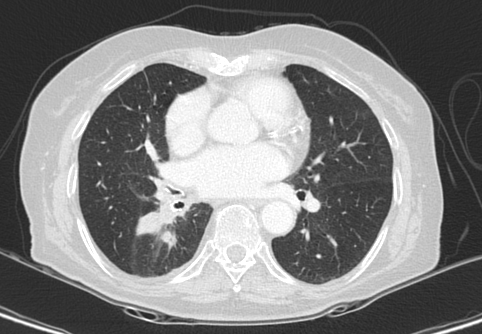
CT of the chest, contrast-enhanced, axial image, lung window.
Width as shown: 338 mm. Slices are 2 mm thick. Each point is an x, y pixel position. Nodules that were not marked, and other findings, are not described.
- Findings: This slice shows a solid mass of about 2.8 x 1.2 cm in the right lung, posteriorly.
- Position: It lies at (152, 223).